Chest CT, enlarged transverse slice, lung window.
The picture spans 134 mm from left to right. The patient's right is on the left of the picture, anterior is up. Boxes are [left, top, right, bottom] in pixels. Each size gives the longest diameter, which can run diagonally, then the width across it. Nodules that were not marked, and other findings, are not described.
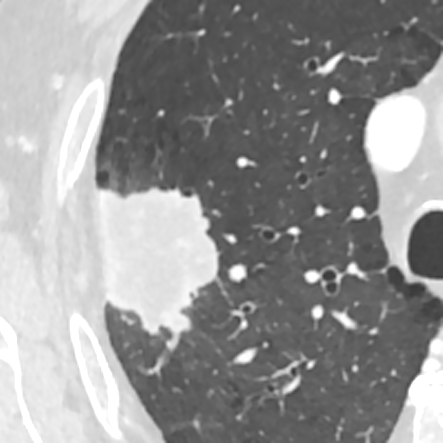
Findings: This slice shows a solid mass of about 54 x 39 mm in the lung, abutting the pleura. It is of uniform soft-tissue density and hides the vessels within it. Position: [98, 185, 217, 352].
IMPRESSION: Solid mass in the lung, 54 mm.